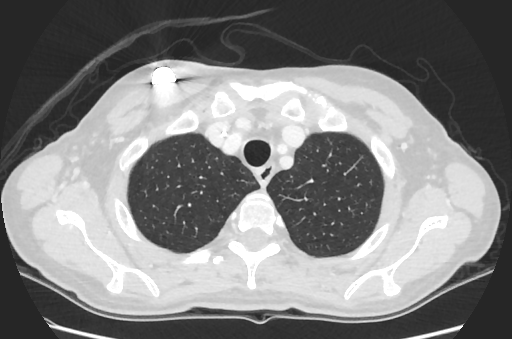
CT of the lungs with intravenous contrast, series of four axial images, cranial to caudal, lung window.
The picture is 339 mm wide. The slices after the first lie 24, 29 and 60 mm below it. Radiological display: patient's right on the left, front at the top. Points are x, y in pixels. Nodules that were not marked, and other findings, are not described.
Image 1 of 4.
No marked nodule on this slice.
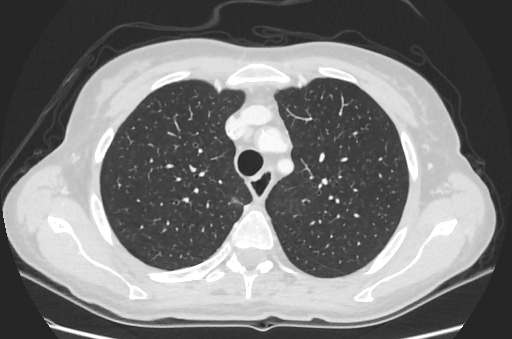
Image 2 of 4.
There is a solid pulmonary nodule in the right upper lobe, measuring about 0.5 x 0.4 cm. This slice passes near its upper edge. Location on the image: (234, 200).
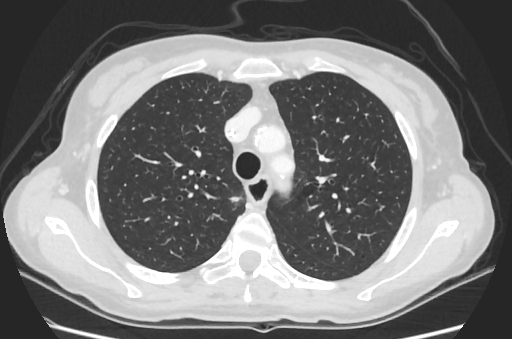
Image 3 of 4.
At this level it is about 0.9 x 0.5 cm. Location on the image: (234, 200).
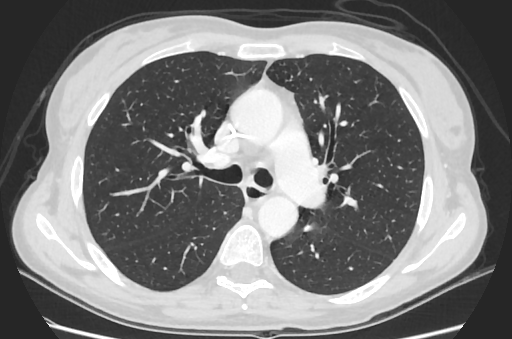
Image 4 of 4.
No marked nodule on this slice.
Summary: Solid pulmonary nodule in the right upper lobe. It has a volume of about 190 mm³ and a craniocaudal extent of 8 mm.